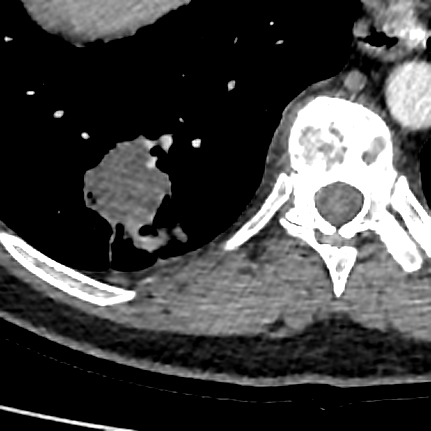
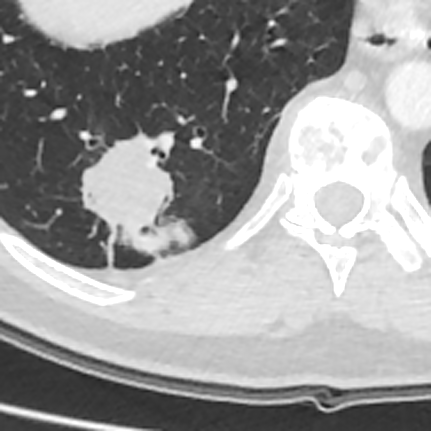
CT of the lungs, enlarged axial image, shown in a soft-tissue window and a lung window.
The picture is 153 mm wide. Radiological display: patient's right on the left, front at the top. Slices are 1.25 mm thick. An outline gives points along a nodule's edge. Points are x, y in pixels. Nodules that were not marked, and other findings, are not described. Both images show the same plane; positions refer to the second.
There is a solid mass in the lung, measuring about 4.6 x 3.7 cm. It is of uniform soft-tissue density and hides the vessels within it. On the soft-tissue window it remains visible, about 20 HU. Its edge follows (129, 138) (83, 172) (83, 201) (112, 239) (125, 234) (140, 251) (163, 256) (191, 244) (192, 236) (185, 223) (166, 217) (171, 182) (166, 172) (148, 165) (148, 139).